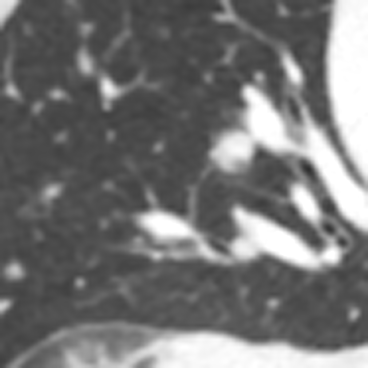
CT of the chest, enlarged axial slice, lung window.
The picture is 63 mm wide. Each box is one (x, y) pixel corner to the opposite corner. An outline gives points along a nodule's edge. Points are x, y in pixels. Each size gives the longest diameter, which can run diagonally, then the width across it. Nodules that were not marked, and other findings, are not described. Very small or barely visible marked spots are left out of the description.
FINDINGS: At least three nodules are seen on this slice. (1) 5 mm nodule, away from the chest wall, within (4, 261) to (31, 284). (2) 4 mm nodule, away from the chest wall, within (44, 186) to (66, 201). (3) 8 mm solid nodule, surrounded by aerated lung, outline 252,140 239,131 219,135 210,152 214,171 248,172 256,156.
Summary: Multiple pulmonary nodules, up to 8 mm here.